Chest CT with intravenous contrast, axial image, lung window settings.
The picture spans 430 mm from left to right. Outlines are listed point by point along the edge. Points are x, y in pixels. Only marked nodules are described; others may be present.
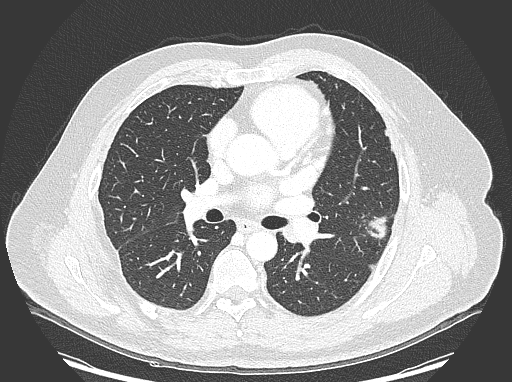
A solid nodule is seen in the left mid lung; it measures about 1.7 x 1.5 cm on this slice. Outline: 382,217 377,220 374,220 369,225 375,227 378,230 380,235 384,237 386,228 386,219 384,217.